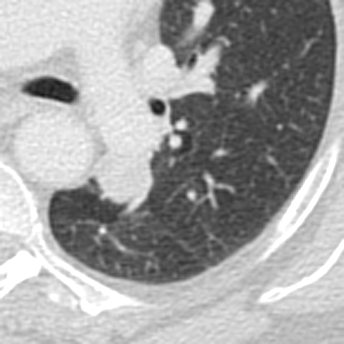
Thoracic CT, targeted axial slice, lung window settings.
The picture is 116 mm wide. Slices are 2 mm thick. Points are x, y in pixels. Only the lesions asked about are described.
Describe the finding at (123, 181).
Solid nodule, about 21 by 19 mm.